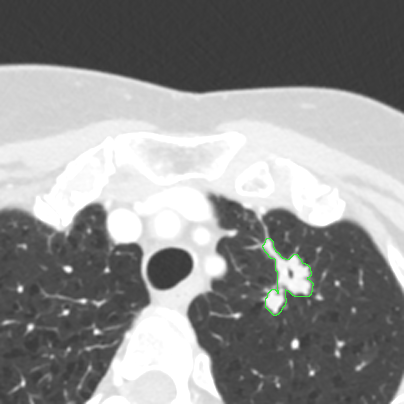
CT of the lungs, axial image, magnified, lung window.
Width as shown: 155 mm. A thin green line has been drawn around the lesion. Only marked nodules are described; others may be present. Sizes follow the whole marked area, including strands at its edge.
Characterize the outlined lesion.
A solid nodule is seen in the lung; it measures about 2.8 x 1.8 cm on this slice.